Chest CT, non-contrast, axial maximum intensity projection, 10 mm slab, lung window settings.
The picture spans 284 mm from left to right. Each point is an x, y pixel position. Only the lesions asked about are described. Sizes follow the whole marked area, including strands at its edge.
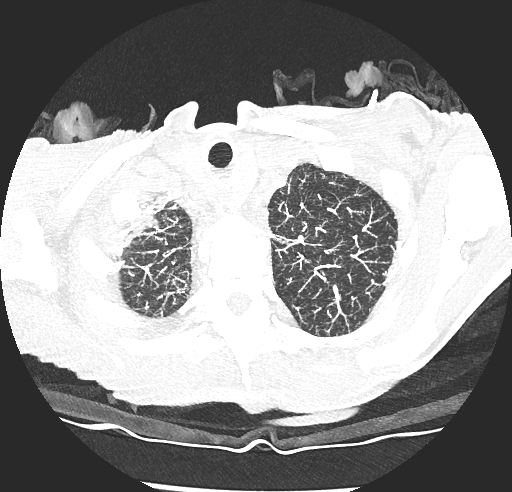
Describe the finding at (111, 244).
Irregular mass or group of merging nodules in the right lung, about 62 x 24 mm.